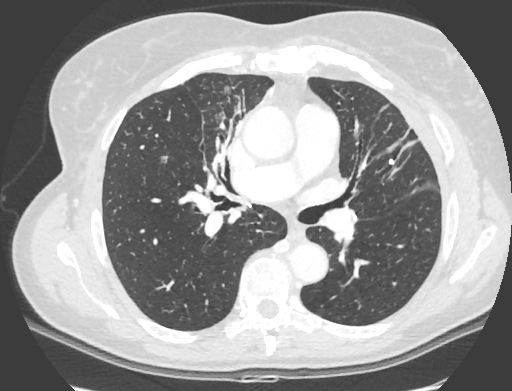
Chest CT, contrast-enhanced, axial image, lung window settings.
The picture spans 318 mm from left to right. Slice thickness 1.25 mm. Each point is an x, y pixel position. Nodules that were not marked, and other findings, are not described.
Description: There is a lung nodule in the right mid zone, away from the chest wall, measuring about 6 x 4 mm. Location on the image: (163, 160).
IMPRESSION: Right mid zone: lung nodule, 6 mm.